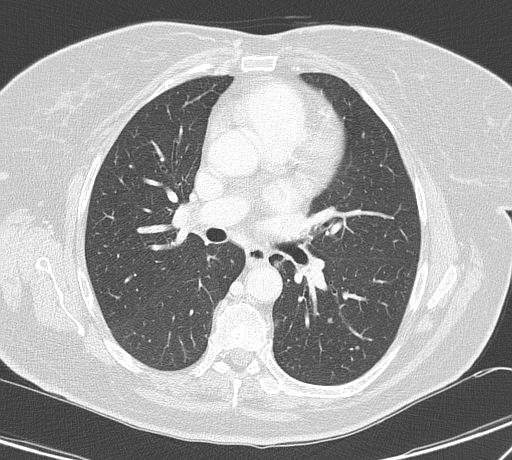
Chest CT, axial image, lung window settings.
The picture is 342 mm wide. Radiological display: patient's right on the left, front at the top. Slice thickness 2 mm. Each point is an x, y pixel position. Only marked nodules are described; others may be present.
This slice shows two pulmonary nodules. (1) 5 mm nodule in the mid zone of the left lung, posteriorly, surrounded by aerated lung, at (330, 320). (2) 3 mm nodule in the mid zone of the left lung, posterior, at (357, 348).